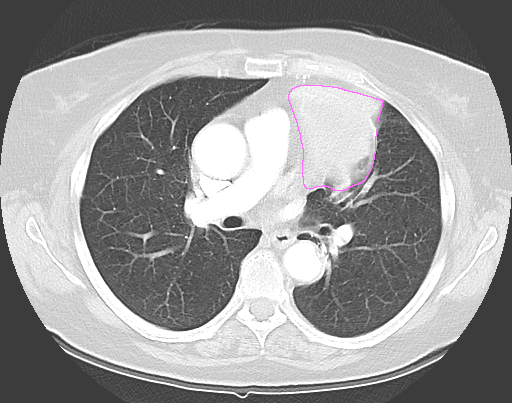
Chest CT, contrast-enhanced, axial image, lung window (level -600, width 1600 HU).
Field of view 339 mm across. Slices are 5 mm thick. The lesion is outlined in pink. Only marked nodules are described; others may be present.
- Findings: There is a solid mass in the left lung, anteriorly, measuring about 76 x 74 mm.